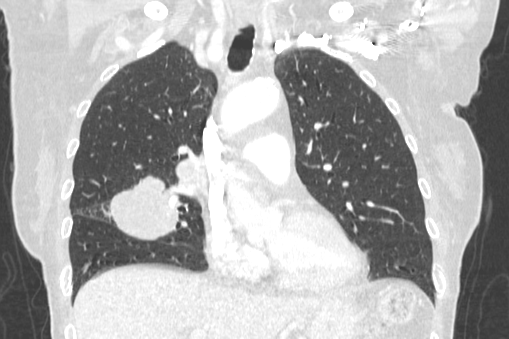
CT of the chest, coronal reformat, lung window settings.
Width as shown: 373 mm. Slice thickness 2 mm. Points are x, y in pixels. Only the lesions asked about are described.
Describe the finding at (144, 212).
Solid mass in the right lung, about 52 x 49 mm.